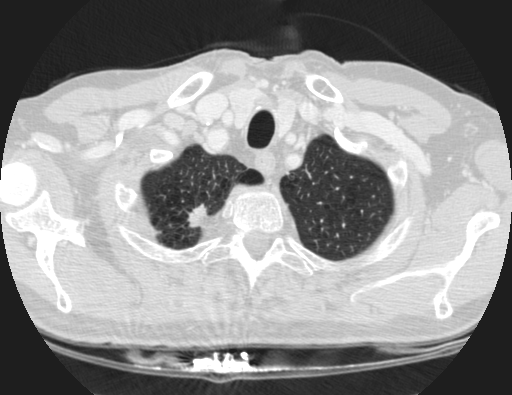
Thoracic CT, contrast-enhanced, five axial slices from top to bottom, lung window.
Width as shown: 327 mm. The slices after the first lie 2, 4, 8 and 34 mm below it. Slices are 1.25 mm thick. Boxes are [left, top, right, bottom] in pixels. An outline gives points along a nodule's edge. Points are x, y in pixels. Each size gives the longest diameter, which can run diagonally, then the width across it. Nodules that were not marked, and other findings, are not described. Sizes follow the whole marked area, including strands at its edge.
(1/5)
Solid lung nodule in the right upper lobe, posterior, about 18 by 10 mm. Its outline runs through 203,203 201,203 198,207 194,208 190,212 187,221 190,223 189,227 199,227 206,215 206,208 204,207.
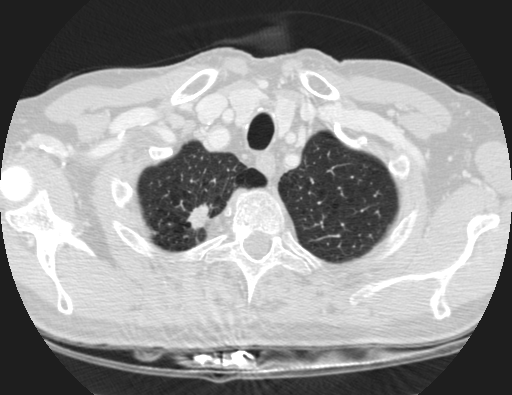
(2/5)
It measures about 19 by 13 mm on this slice. This is its widest level. It is of uniform soft-tissue density and hides the vessels within it. Its outline runs through 205,203 198,208 195,208 191,212 188,220 195,230 202,228 209,221 209,217 207,216 208,208.
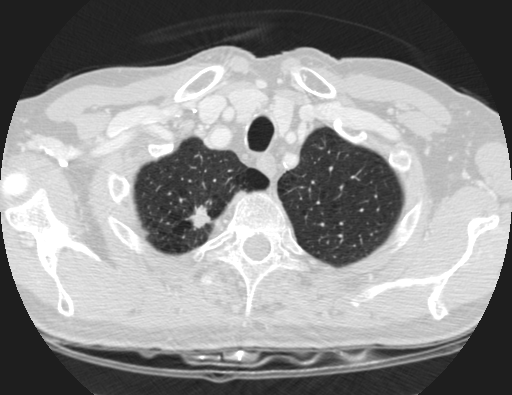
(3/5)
The lung nodule measures about 17 by 15 mm here. Its outline runs through 202,205 196,208 195,214 189,218 192,220 195,230 197,228 200,229 206,223 211,222 210,218 207,215 206,207.
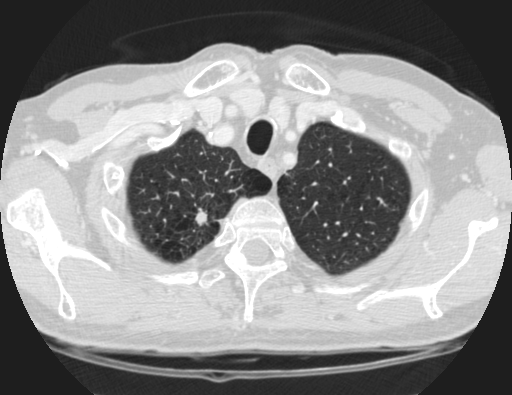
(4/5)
The lung nodule measures about 10 by 7 mm here. It is larger on the slices above. It lies within [196, 211, 207, 226].
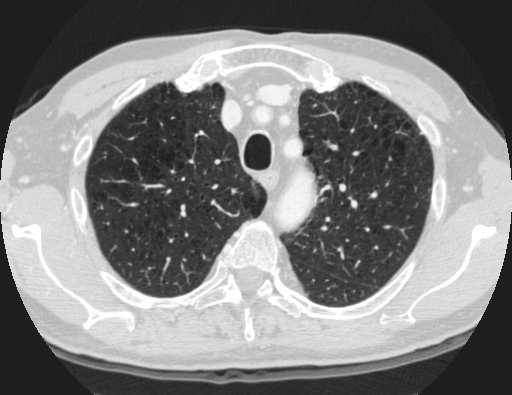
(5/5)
No nodule is marked on this slice.
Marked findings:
Solid lung nodule in the right upper lobe. It is 19 by 13 mm at its widest and spans 15 mm craniocaudally.